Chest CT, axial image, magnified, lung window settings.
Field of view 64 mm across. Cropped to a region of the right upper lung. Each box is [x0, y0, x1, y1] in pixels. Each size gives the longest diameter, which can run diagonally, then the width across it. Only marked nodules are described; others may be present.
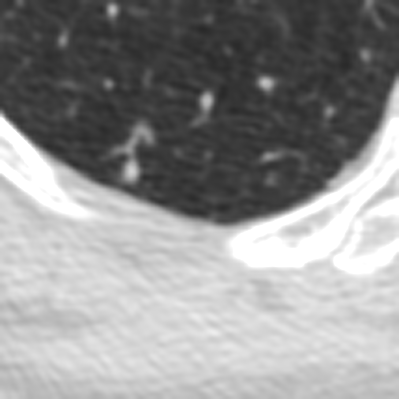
There is a nodule in the right upper zone, peripheral, measuring about 4 by 2 mm. It lies within [127, 161, 141, 182].